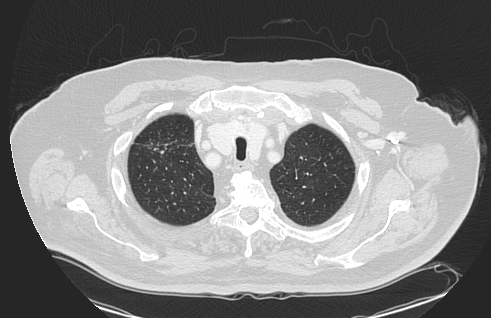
Thoracic CT with intravenous contrast, whole-chest slice followed by magnified views.
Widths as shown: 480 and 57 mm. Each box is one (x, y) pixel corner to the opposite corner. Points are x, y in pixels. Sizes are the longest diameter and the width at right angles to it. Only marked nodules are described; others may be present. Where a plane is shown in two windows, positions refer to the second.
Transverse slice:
This slice shows a pulmonary nodule of about 5 mm in the right upper lobe, away from the chest wall. Position: (161, 152).
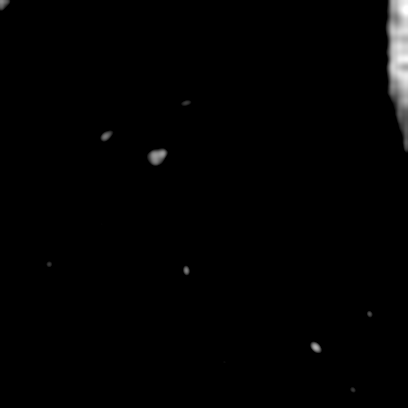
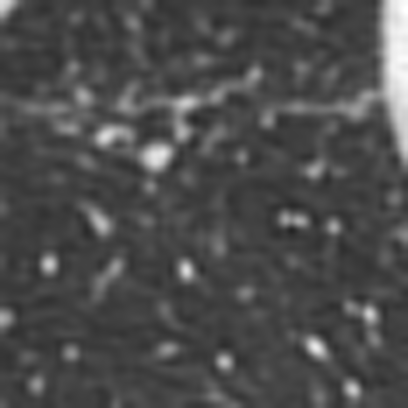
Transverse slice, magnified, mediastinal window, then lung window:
This slice shows a pulmonary nodule of about 5 mm in the right upper lobe, surrounded by aerated lung. It lies within (141, 148) to (175, 175).
Summary: Pulmonary nodule in the right upper lobe, up to 5 mm on these images.